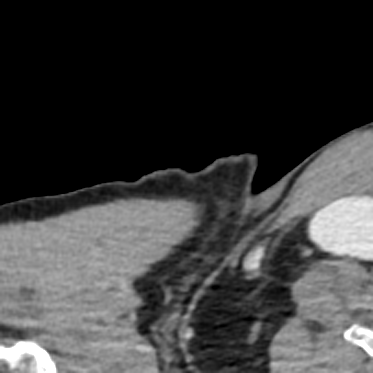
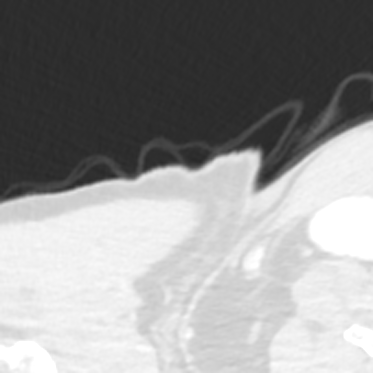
Chest CT, targeted transverse slice, mediastinal window, then lung window.
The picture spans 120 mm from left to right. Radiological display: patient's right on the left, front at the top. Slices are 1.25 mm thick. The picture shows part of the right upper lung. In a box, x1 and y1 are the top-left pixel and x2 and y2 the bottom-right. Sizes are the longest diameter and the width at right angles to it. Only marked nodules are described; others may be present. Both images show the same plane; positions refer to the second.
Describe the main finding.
There is a solid lesion in the right upper lung, abutting the pleura, measuring about 24 by 16 mm.
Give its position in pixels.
Position: x1=204 y1=178 x2=278 y2=229.